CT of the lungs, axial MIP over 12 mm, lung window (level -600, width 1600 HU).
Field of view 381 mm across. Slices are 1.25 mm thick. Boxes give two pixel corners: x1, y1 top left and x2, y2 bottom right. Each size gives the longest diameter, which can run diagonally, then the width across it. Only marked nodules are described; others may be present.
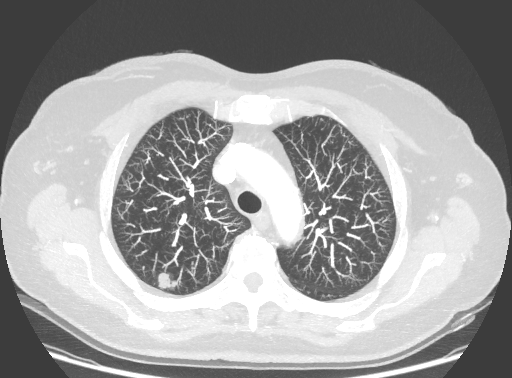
{"findings": "There is a solid nodule in the right upper lung, posteriorly, measuring about 15 by 11 mm.", "position": "It lies within x1=159 y1=274 x2=177 y2=288.", "impression": "Right upper lung: solid nodule, 15 mm."}